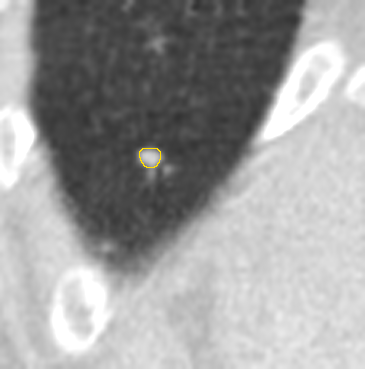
Chest CT, magnified coronal reformatted image, lung window settings.
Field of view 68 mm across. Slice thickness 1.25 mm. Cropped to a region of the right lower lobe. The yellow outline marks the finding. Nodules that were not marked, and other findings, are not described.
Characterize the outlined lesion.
Lung nodule in the right lower lobe, about 4 mm.